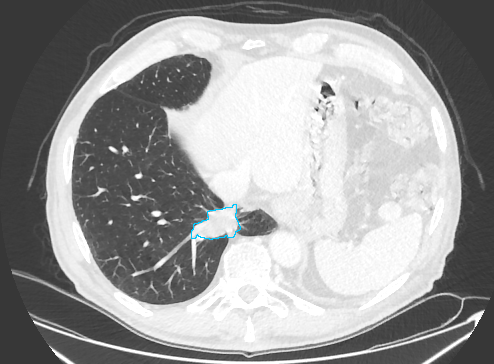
Chest CT, contrast-enhanced, axial image, lung window (level -600, width 1500 HU).
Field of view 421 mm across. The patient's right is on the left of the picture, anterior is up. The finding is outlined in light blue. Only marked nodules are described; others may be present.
Findings: There is an irregularly shaped solid mass in the lung, measuring about 46 by 29 mm. It is of uniform soft-tissue density and hides the vessels within it.